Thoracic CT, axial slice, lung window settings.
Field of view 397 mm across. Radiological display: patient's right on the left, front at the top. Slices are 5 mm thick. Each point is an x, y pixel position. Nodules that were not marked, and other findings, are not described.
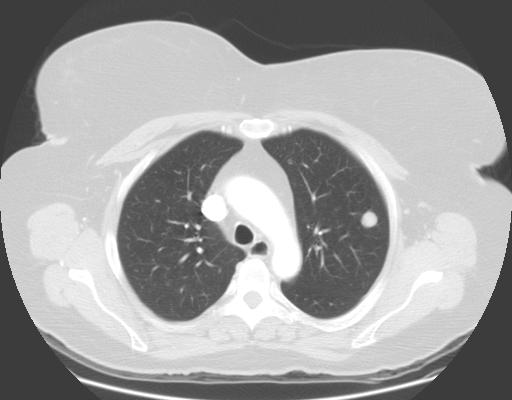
- Findings: A round solid nodule is seen in the left upper zone, close to the pleura; it measures about 15 x 13 mm on this slice.
- Position: It lies at (370, 219).
- Impression: Solid nodule in the upper zone of the left lung, 15 mm.